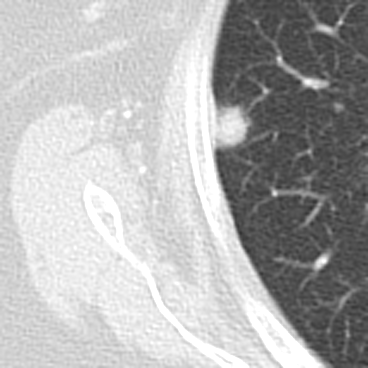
Thoracic CT, axial image, magnified, lung window (level -550, width 1400 HU).
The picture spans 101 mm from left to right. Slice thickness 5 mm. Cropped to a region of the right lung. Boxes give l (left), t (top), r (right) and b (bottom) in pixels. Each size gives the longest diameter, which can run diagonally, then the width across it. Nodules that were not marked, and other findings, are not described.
This slice shows a solid lung nodule of about 13 by 9 mm in the right lung. Position: l=217, t=105, r=248, b=150.